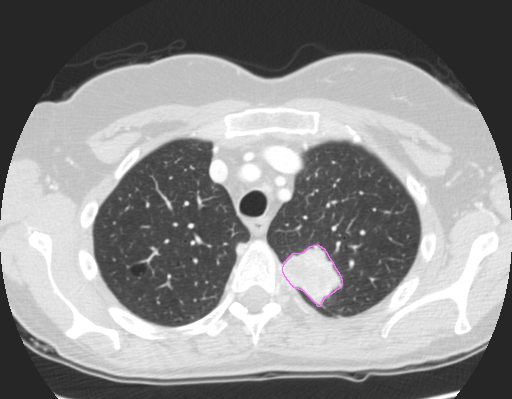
CT of the chest, contrast-enhanced, axial slice, lung window.
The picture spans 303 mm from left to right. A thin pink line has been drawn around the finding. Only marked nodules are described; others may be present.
FINDINGS: This slice shows a solid mass of about 36 by 33 mm in the upper zone of the left lung, posteriorly. It is dense throughout, with no ground-glass part.
Conclusion: Left upper zone: solid mass, 36 mm.